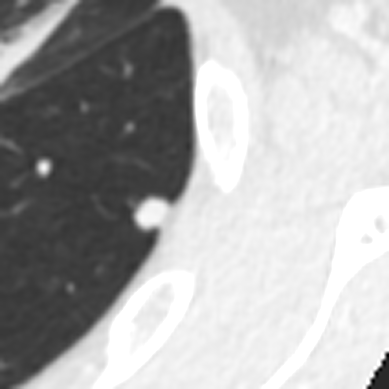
Thoracic CT, magnified axial slice, lung window (level -550, width 1400 HU).
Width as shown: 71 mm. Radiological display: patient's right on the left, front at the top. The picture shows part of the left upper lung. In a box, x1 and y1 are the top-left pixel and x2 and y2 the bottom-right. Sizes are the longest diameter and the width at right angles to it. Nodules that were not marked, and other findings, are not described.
Description: Solid nodule in the left upper zone, about 0.6 x 0.5 cm. It lies within x1=139 y1=202 x2=168 y2=227.